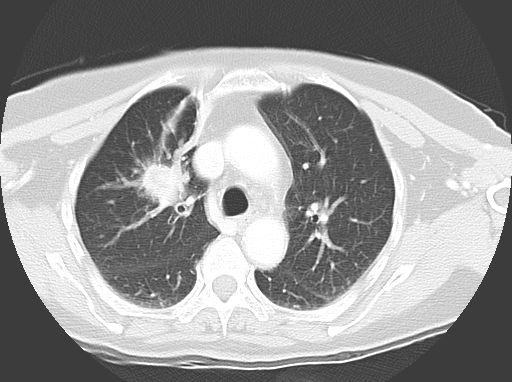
CT of the lungs, contrast-enhanced, axial slice, lung window (level -600, width 1600 HU).
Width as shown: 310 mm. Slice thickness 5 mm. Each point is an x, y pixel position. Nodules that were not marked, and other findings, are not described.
On this image: This slice shows a solid lung mass of about 27 by 22 mm in the right lung. It is of uniform soft-tissue density and hides the vessels within it. Location on the image: (159, 181).